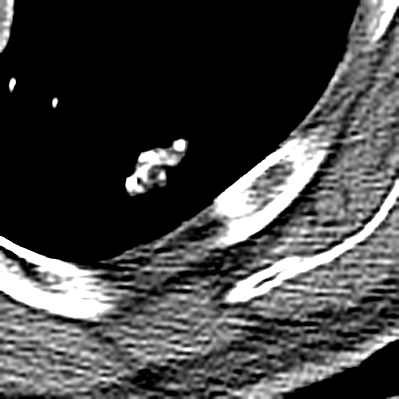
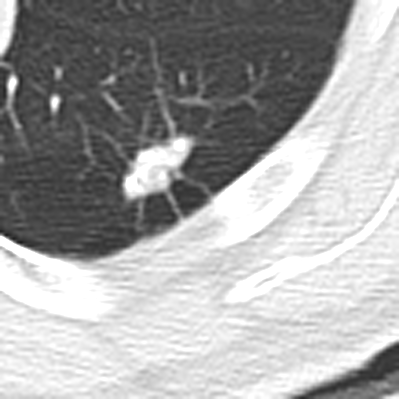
Chest CT, targeted axial image, mediastinal window, then lung window.
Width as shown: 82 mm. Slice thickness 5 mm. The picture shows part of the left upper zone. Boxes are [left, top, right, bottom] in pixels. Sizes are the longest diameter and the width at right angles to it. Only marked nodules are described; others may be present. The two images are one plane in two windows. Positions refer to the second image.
Description: A solid lung nodule is seen in the left upper zone, peripheral; it measures about 20 x 10 mm on this slice. It is of soft-tissue attenuation, about 10 HU. Distance to the pleura is about 6 mm. Its bounding box is [121, 135, 197, 204].
Conclusion: Upper zone of the left lung: solid lung nodule, 20 mm.